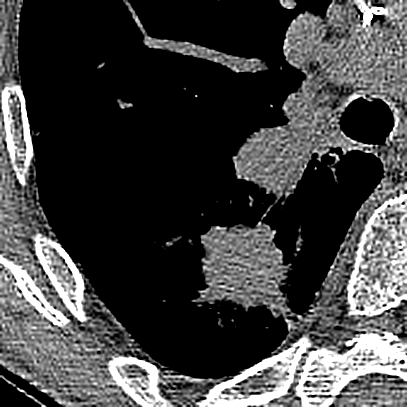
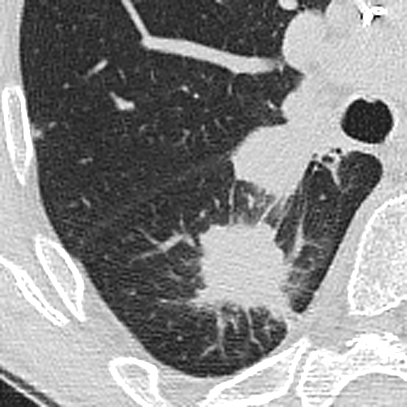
Chest CT, targeted transverse slice, mediastinal window, then lung window.
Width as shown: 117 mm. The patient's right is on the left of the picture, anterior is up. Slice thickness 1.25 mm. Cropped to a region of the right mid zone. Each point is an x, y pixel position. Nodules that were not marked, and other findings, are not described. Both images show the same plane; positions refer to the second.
On this image: This slice shows three pulmonary lesions. (1) 5 mm lung nodule in the right lung, at (37, 134). (2) 37 by 33 mm solid lung mass in the mid zone of the right lung, at (244, 270). (3) Solid lung nodule, 22 by 21 mm, in the right mid lung, at (273, 159).
Summary: Multiple pulmonary lesions, up to 37 mm here.